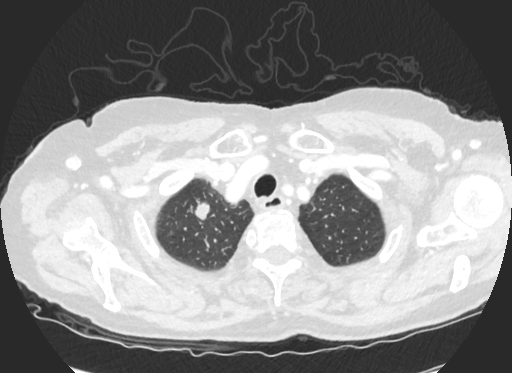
CT of the chest, contrast-enhanced, series of six axial images, cranial to caudal, lung window (level -550, width 1400 HU).
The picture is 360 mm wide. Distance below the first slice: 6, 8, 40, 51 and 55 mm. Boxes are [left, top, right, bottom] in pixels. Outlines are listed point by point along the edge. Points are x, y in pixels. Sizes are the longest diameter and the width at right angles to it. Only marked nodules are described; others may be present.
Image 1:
Solid nodule in the right upper lobe, surrounded by aerated lung, about 12 x 11 mm. It is dense throughout, with no ground-glass part. Its outline runs through 204,203 200,204 196,211 196,215 201,219 206,218 206,215 210,209 210,206.
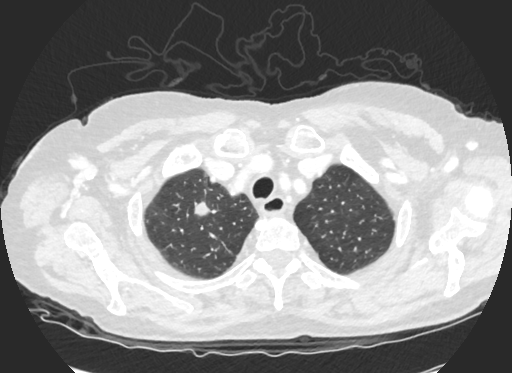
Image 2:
Solid nodule in the right upper lobe, about 10 x 10 mm. Location on the image: [196, 202, 209, 215].
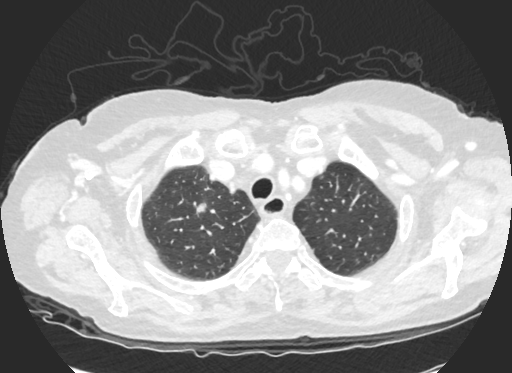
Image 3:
This slice shows a solid nodule of about 6 mm in the right upper lobe. This slice passes near its lower edge. Its bounding box is [197, 205, 204, 212].
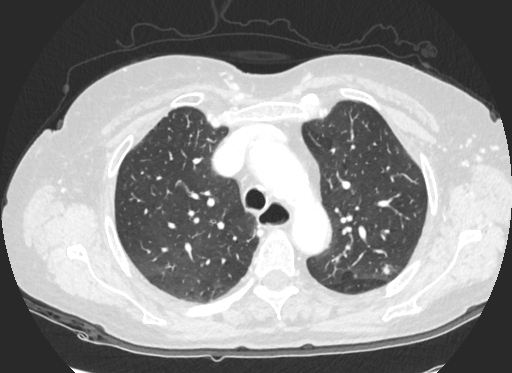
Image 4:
A solid nodule is seen in the left upper zone, posterior; it measures about 5 mm on this slice. Location on the image: (387, 271).
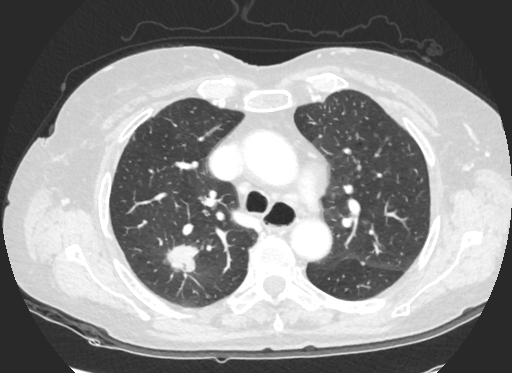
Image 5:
This slice shows a solid nodule of about 23 x 21 mm in the right lung, posteriorly, away from the chest wall. Outline: 168,253 167,259 171,266 187,272 194,271 195,264 193,258 198,252 198,250 195,247 190,245 188,246 182,245 173,248.
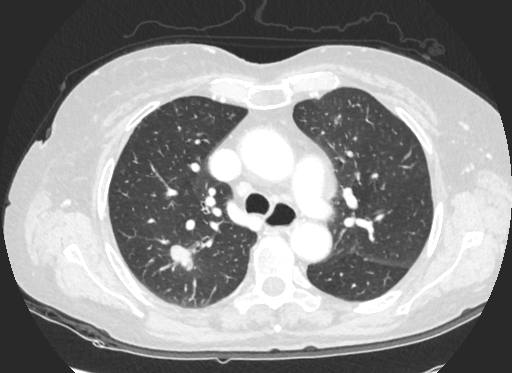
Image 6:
There is a solid nodule in the right lung, posterior, measuring about 18 x 13 mm. Its edge follows 174,246 171,251 171,257 182,266 190,265 192,262 191,253 179,245.
Impression: Multiple pulmonary nodules in both lungs.